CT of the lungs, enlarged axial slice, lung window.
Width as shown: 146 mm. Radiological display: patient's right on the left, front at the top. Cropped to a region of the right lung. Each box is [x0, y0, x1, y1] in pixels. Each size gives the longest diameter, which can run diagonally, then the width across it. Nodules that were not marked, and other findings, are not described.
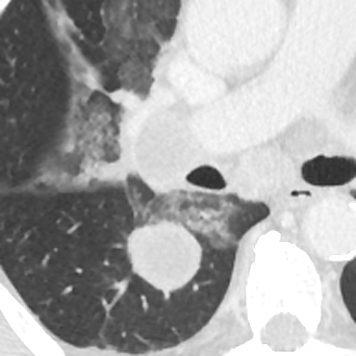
Findings: Solid mass in the right lung, about 3.1 x 2.9 cm. Location on the image: [128, 223, 201, 295].